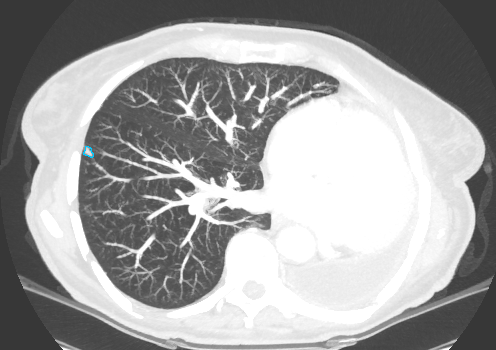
Thoracic CT, 11 mm axial MIP, lung window (level -600, width 1500 HU).
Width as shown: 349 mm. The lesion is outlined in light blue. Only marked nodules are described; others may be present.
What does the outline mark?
An irregular nodule or cluster of touching nodules is seen in the right lung; it measures about 0.7 x 0.5 cm on this projection.